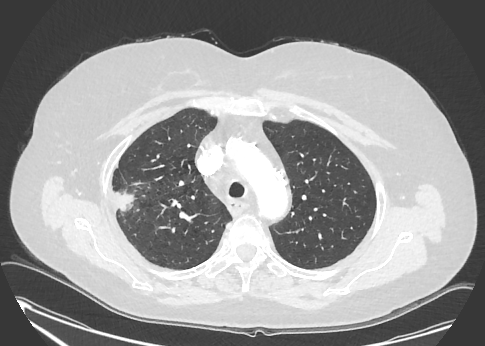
CT of the lungs, contrast-enhanced, axial image through the upper lungs, lung window (level -600, width 1500 HU).
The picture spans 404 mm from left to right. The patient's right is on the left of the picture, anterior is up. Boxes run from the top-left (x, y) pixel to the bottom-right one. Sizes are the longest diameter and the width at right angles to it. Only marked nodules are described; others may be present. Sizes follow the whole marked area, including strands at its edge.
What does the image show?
This slice shows a solid mass of about 2.2 x 2.1 cm in the right upper lobe.
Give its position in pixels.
Location on the image: (110, 189) to (132, 213).